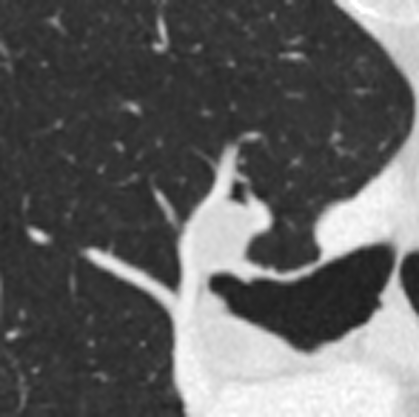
Thoracic CT, coronal reformat, magnified, lung window (level -450, width 1500 HU).
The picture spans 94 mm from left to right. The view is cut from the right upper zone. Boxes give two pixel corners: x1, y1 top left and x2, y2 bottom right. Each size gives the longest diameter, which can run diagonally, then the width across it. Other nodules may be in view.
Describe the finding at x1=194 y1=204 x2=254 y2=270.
Solid nodule in the upper zone of the right lung, about 17 x 14 mm.